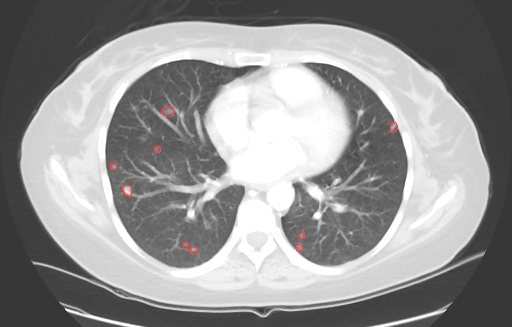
Thoracic CT with intravenous contrast, axial slice, lung window settings.
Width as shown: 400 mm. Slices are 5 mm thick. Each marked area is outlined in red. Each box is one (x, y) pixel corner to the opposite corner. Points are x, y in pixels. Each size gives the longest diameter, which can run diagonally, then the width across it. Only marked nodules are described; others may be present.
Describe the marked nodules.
There are nine pulmonary nodules on this slice. (1) 4 mm nodule in the right lower zone, subpleural, at (113, 166). (2) 8 x 6 mm nodule in the lower zone of the right lung, within (123, 186) to (130, 195). (3) Nodule, 4 mm, in the right lower lung, away from the chest wall, at (157, 149). (4) 9 x 7 mm nodule in the lower zone of the right lung, anterior, away from the chest wall, within (162, 107) to (173, 115). (5) 4 mm nodule in the right lower lung, posterior, away from the chest wall, at (185, 245). (6) Nodule, 5 mm, in the lower zone of the right lung, posterior, subpleural, within (190, 248) to (196, 253). (7) 5 mm nodule in the left lung, posterior, at (299, 248). (8) Nodule, 4 mm, in the left lung, posteriorly, at (301, 235). (9) Nodule, 7 x 4 mm, in the lower zone of the left lung, in contact with the chest wall pleura, at (393, 127).